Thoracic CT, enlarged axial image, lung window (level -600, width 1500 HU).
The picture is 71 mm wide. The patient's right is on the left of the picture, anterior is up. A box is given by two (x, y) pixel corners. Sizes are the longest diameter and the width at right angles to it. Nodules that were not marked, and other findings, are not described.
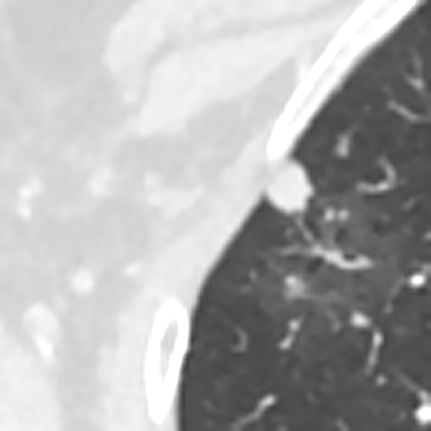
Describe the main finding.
Solid lesion in the lung, against the costal pleura, about 8 x 6 mm.
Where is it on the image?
It lies within (273, 167)-(307, 210).